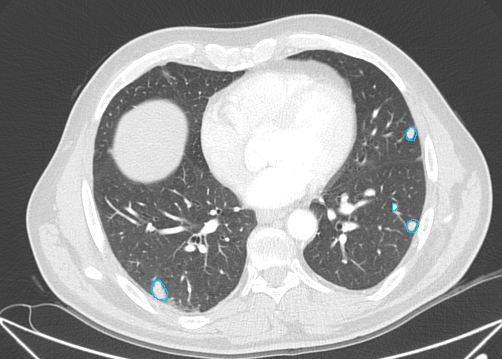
Thoracic CT with intravenous contrast, transverse slice, lung window.
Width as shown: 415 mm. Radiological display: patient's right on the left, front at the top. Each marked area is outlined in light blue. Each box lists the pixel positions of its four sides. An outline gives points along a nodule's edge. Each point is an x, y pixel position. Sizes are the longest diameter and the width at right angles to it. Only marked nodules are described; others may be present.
This slice shows four pulmonary nodules. (1) 17 x 10 mm solid nodule in the right lower lung, posteriorly, abutting the pleura, outline (155, 281) (152, 286) (152, 291) (154, 295) (158, 298) (165, 299) (166, 298) (166, 292) (163, 288) (163, 286) (159, 281). (2) Nodule, 5 mm, in the left lower lung, at (394, 205). (3) 10 x 7 mm nodule in the lower zone of the left lung, within left=407, top=128, right=415, bottom=139. (4) 10 x 9 mm nodule in the left lower lung, posterior, against the costal pleura, within left=407, top=220, right=417, bottom=231.